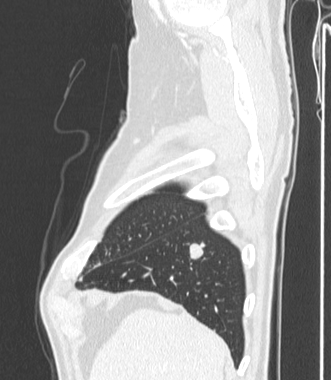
Chest CT, sagittal reformatted image, lung window (level -600, width 1500 HU).
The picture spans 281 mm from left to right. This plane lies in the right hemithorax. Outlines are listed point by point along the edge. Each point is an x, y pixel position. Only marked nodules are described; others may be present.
Description: There are two pulmonary nodules on this plane. (1) 6 by 4 mm nodule in the lower zone of the right lung, anterior, at (81, 279). (2) Solid nodule, 15 by 12 mm, in the right lung, outline 192,243 189,248 190,254 193,259 197,259 203,255 203,248 200,247 196,243.
Summary: Multiple pulmonary nodules, up to 15 mm here.